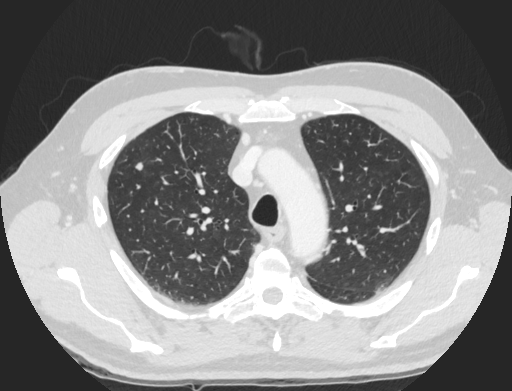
Thoracic CT, contrast-enhanced, an overview slice, then enlarged views.
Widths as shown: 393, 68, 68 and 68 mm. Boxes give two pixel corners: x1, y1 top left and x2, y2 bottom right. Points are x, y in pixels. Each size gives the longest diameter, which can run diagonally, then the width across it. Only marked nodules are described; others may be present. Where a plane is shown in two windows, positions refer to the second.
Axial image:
This slice shows a nodule of about 5 mm in the right upper lobe, anteriorly, surrounded by aerated lung. Position: (139, 166).
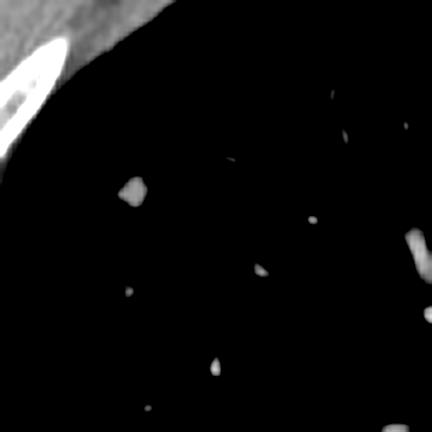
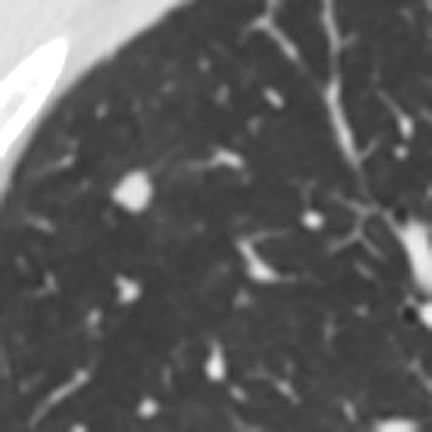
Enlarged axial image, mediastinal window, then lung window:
Nodule in the right upper lobe, away from the chest wall, about 5 mm. Its bounding box is x1=119 y1=177 x2=145 y2=206.
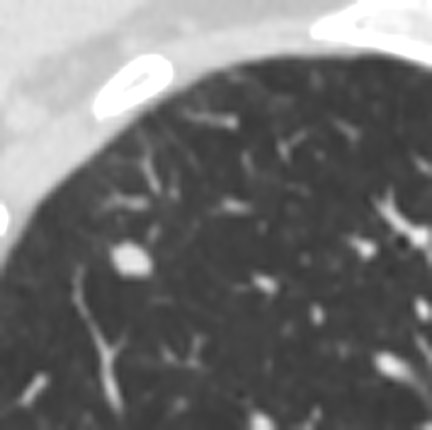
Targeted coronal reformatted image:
Nodule in the right upper lobe, about 5 mm. Location on the image: x1=120 y1=247 x2=144 y2=271.
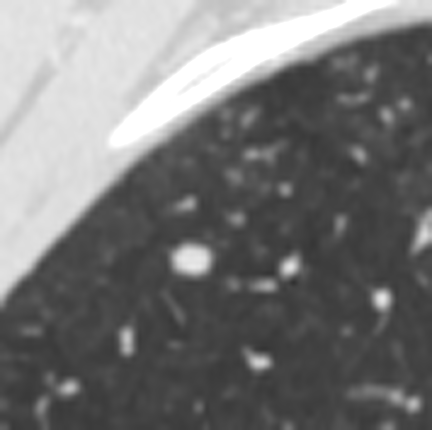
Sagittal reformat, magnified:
This plane shows a nodule of about 4 mm in the right upper lobe. Location on the image: x1=181 y1=247 x2=206 y2=271.
IMPRESSION: Nodule in the right upper lobe. It is 5 mm at its widest and spans 4 mm craniocaudally.